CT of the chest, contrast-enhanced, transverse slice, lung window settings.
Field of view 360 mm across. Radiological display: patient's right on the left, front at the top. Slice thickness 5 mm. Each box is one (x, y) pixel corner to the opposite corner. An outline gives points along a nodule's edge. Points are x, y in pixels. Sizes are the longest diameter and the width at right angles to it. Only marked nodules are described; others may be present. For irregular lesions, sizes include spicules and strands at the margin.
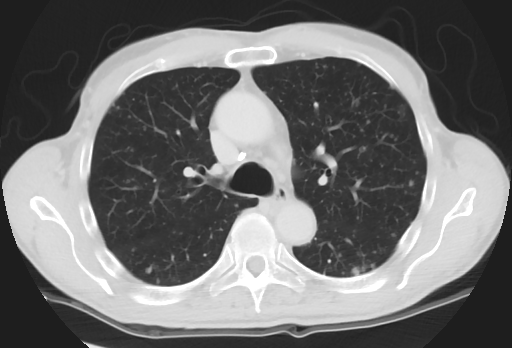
On this image: At least five nodules are seen on this slice. (1) 0.6 x 0.4 cm nodule in the right upper zone, posteriorly, close to the pleura, within (146, 266) to (152, 273). (2) 0.4 x 0.4 cm nodule in the right upper lung, posteriorly, abutting the pleura, at (158, 281). (3) 2.0 x 0.7 cm irregular nodule or cluster of touching nodules in the mid zone of the left lung, posterior, outline 376,261 365,266 355,266 351,269 350,272 352,274 364,273 369,268 374,268 376,266. (4) 0.4 x 0.4 cm nodule in the left upper zone, posterior, close to the pleura, at (393, 235). (5) Nodule, 0.6 x 0.4 cm, in the upper zone of the left lung, at (412, 182).
Conclusion: Multiple pulmonary nodules in both lungs, up to 2.0 cm here.